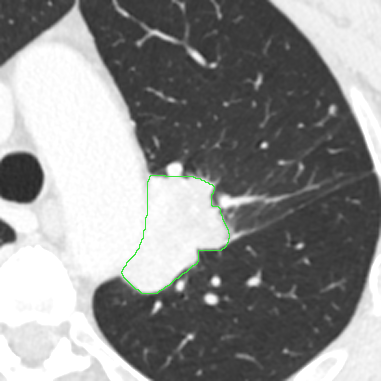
Chest CT, targeted axial slice, lung window settings.
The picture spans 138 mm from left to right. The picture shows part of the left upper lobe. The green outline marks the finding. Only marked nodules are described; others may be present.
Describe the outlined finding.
A solid lung mass is seen in the left upper lobe; it measures about 46 by 36 mm on this slice.